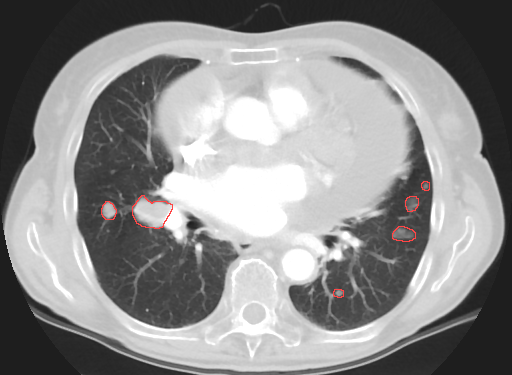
Chest CT, transverse slice, lung window (level -450, width 1500 HU).
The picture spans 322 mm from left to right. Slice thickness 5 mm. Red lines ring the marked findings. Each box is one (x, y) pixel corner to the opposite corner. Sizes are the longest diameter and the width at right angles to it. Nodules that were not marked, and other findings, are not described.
FINDINGS: There are six pulmonary nodules on this slice. (1) Nodule, 11 by 9 mm, in the right mid lung, surrounded by aerated lung, within (102, 202) to (115, 218). (2) 25 by 22 mm solid nodule in the right mid zone, against the mediastinum or hilum, within (133, 196) to (171, 227). (3) 6 mm nodule in the left lung, posteriorly, surrounded by aerated lung, within (334, 290) to (342, 296). (4) Nodule, 14 by 9 mm, in the left lung, close to the pleura, within (393, 227) to (414, 240). (5) 10 by 7 mm nodule in the left lung, within (406, 197) to (417, 210). (6) Nodule, 5 mm, in the left lung, close to the pleura, within (422, 182) to (428, 189).
IMPRESSION: Six pulmonary nodules in both lungs, the largest 25 mm on this slice.